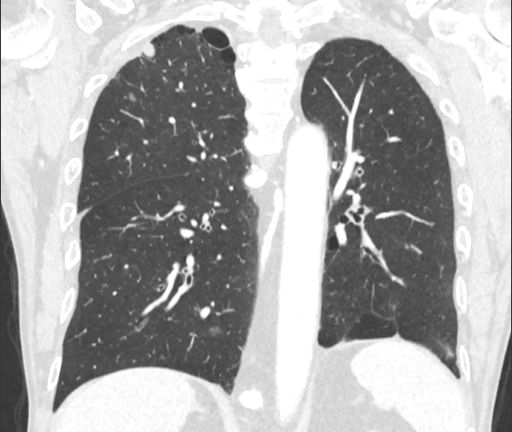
CT of the lungs with intravenous contrast, coronal reformatted image, lung window (level -600, width 1500 HU).
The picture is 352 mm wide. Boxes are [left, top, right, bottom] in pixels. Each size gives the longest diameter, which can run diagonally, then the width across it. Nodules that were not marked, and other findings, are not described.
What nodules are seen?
Two nodules are seen on this plane. (1) Nodule, 5 mm, in the right upper lobe, within [130, 95, 136, 101]. (2) Solid mass, 11 by 9 mm, in the right upper lobe, within [142, 44, 154, 56].